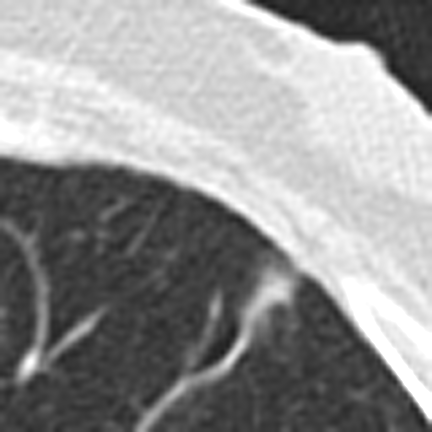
Thoracic CT, series of four magnified axial images, cranial to caudal, lung window.
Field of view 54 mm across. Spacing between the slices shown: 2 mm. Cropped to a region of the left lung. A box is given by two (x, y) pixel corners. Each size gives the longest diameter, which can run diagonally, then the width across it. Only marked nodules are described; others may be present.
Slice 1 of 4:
Solid lung nodule in the left lung, about 6 mm. Its bounding box is (254, 272)-(296, 312).
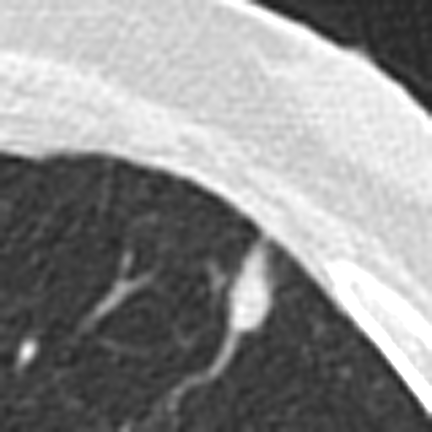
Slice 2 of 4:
Solid lung nodule in the left lung, about 8 x 5 mm. Its bounding box is (238, 272)-(269, 334).
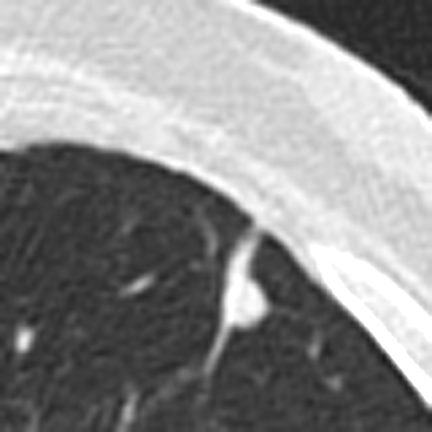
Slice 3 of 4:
A solid lung nodule is seen in the left lung; it measures about 6 x 4 mm on this slice. It is larger on the slices above. Location on the image: (238, 283)-(269, 328).
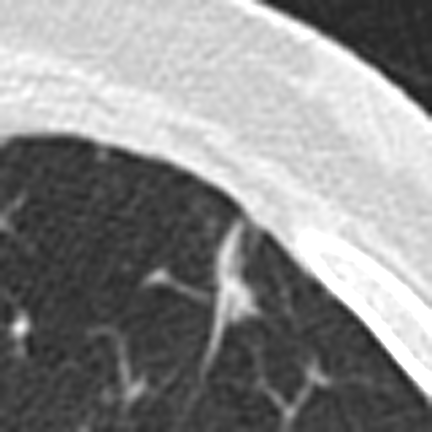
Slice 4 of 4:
This slice shows a solid lung nodule of about 6 x 4 mm in the left lung. This slice passes near its lower edge. Position: (232, 276)-(258, 323).
Conclusion: Solid lung nodule in the left lung, up to 8 mm on these images.